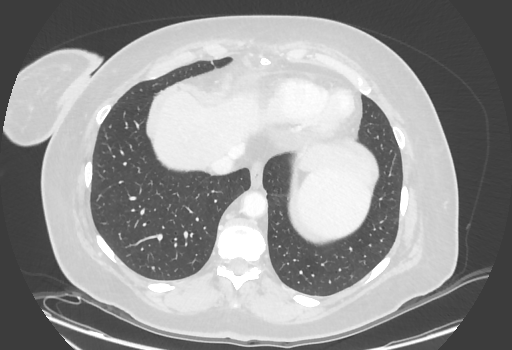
Thoracic CT with intravenous contrast, transverse slice, lung window.
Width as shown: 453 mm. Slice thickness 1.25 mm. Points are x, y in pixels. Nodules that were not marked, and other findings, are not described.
There is a nodule in the right lower lung, posterior, subpleural, measuring about 0.5 x 0.4 cm. Distance to the pleura is about 7 mm. Location on the image: (153, 267).